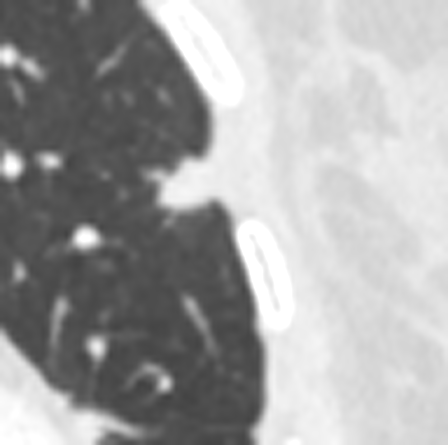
Chest CT, targeted coronal reformatted image, lung window settings.
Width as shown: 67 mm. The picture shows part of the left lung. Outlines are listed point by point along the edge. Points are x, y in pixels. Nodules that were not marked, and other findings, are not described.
- Findings: A solid nodule is seen in the left lung; it measures about 10 x 8 mm on this plane.
- Appearance: It is dense throughout, with no ground-glass part.
- Position: Its outline runs through 208,160 185,160 173,179 160,180 160,202 184,212 211,204 215,186.